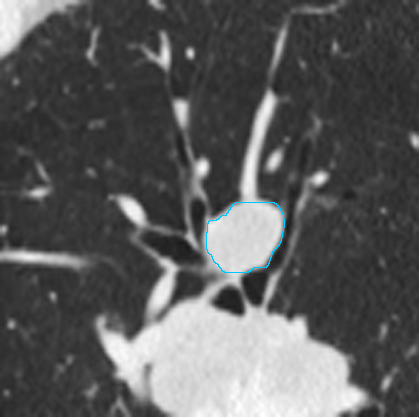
Chest CT, magnified sagittal reconstruction, lung window.
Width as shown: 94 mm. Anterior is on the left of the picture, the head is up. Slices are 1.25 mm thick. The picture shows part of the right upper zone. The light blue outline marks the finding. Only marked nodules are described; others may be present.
There is a solid nodule in the upper zone of the right lung, measuring about 19 by 16 mm.